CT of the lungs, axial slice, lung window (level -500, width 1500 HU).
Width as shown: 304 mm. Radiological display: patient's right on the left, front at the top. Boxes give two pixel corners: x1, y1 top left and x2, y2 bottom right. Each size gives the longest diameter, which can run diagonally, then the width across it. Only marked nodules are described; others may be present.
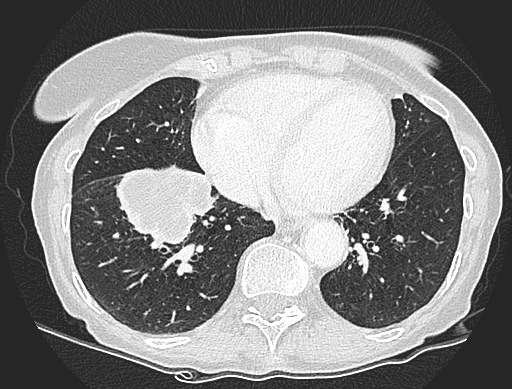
FINDINGS: Solid mass in the right lower lung, about 60 by 48 mm. Location on the image: x1=117 y1=166 x2=216 y2=244.